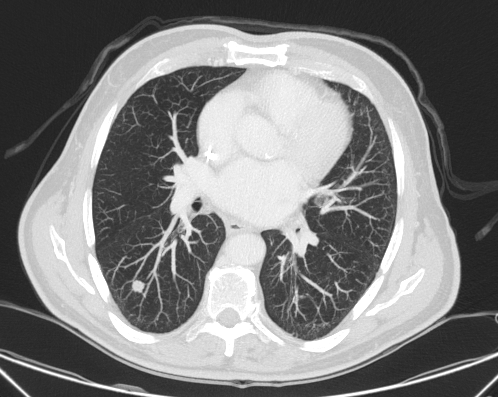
CT of the lungs with intravenous contrast, axial MIP over 9 mm, lung window.
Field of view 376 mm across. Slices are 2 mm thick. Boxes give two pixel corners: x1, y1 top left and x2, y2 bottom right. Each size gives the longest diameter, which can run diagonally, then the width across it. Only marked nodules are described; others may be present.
{"findings": "There is a solid nodule in the right mid lung, posterior, measuring about 1.2 x 1.1 cm.", "position": "x1=132 y1=280 x2=145 y2=293.", "impression": "1.2 cm solid nodule in the right mid lung."}